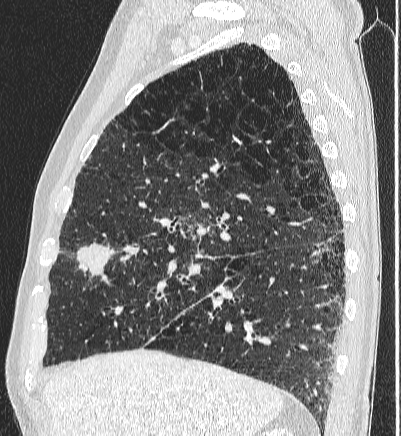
CT of the chest, contrast-enhanced, sagittal reconstruction, lung window settings.
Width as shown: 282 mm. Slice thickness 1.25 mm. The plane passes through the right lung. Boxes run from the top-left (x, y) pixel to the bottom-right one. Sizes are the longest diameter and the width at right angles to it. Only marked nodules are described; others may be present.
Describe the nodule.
Solid mass in the right lung, anterior, about 30 x 25 mm.
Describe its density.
It is dense throughout, with no ground-glass part.
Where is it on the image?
Location on the image: (76, 244) to (115, 275).